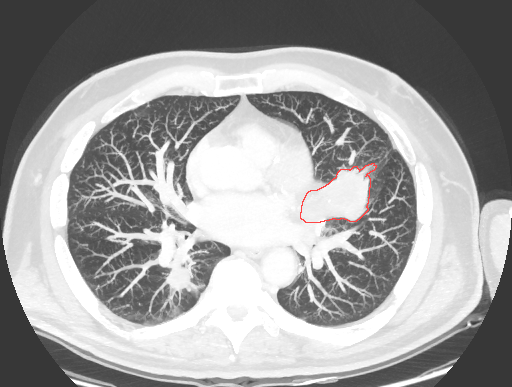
CT of the lungs, contrast-enhanced, 12 mm axial MIP, lung window (level -600, width 1500 HU).
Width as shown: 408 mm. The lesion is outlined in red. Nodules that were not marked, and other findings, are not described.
- Findings: A solid mass is seen in the left lung; it measures about 7.2 x 4.0 cm on this projection.
- Impression: Left lung: solid mass, 7.2 cm.